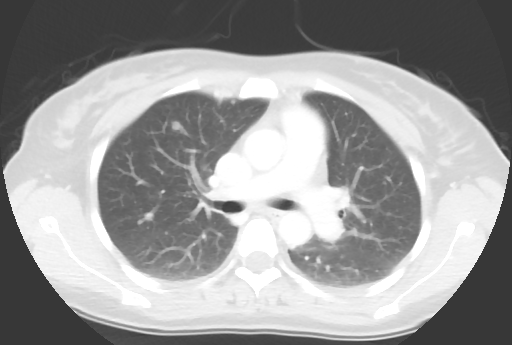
Chest CT, contrast-enhanced, an overview slice, then enlarged views.
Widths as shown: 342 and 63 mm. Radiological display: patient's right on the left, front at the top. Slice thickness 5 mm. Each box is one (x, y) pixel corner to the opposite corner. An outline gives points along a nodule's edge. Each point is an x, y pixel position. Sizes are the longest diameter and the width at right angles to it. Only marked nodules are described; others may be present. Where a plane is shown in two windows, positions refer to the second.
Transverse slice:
Three nodules are seen on this slice. (1) 7 mm nodule in the right mid zone, away from the chest wall, within (145, 212) to (154, 220). (2) 10 x 7 mm nodule in the right lung, anterior, away from the chest wall, within (172, 121) to (184, 132). (3) Nodule, 4 mm, in the right mid lung, anterior, against the mediastinum or hilum, at (233, 102).
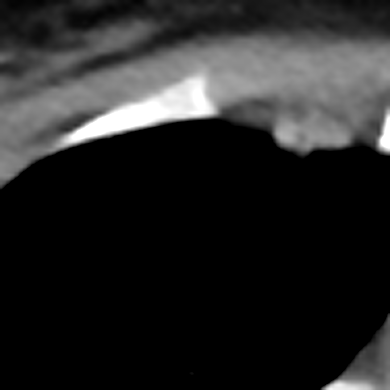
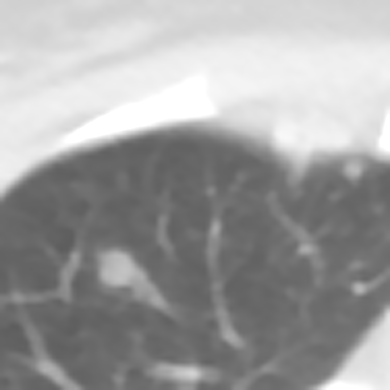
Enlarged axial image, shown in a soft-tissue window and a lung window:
Two nodules are seen on this slice. (1) Nodule, 10 x 7 mm, in the right lung, away from the chest wall, outline 101,257 100,275 109,289 140,298 152,292 152,275 143,262 117,249. (2) 4 mm nodule in the right lung, against the mediastinum or hilum, within (344, 162) to (368, 182).
Impression: Multiple pulmonary nodules in the right lung.